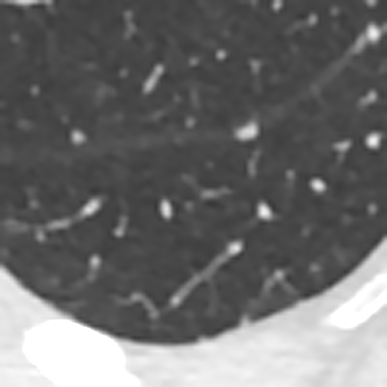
Chest CT, enlarged axial image, lung window.
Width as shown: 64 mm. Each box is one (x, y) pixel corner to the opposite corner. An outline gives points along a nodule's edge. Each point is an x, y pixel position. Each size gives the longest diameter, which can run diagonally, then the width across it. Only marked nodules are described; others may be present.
There are two pulmonary nodules on this slice. (1) 3 mm nodule, surrounded by aerated lung, within (70, 132) to (88, 142). (2) 4 mm nodule, outline 258,126 246,124 234,137 257,138.